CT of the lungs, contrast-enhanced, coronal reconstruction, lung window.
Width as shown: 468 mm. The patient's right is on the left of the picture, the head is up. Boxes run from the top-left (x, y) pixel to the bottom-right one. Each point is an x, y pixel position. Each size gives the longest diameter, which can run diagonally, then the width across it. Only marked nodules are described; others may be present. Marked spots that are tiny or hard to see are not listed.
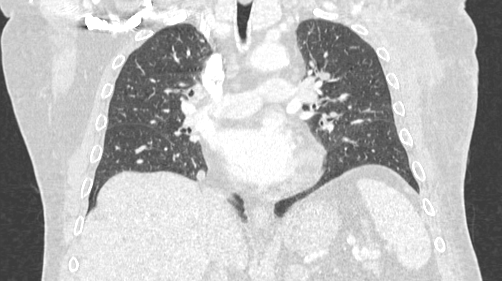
Findings: This plane shows at least two nodules. (1) 10 by 8 mm solid pulmonary nodule in the lower zone of the right lung, within (197, 169) to (205, 178). (2) 4 mm pulmonary nodule in the left lung, at (369, 134).
Conclusion: Multiple pulmonary nodules in both lungs, up to 10 mm here.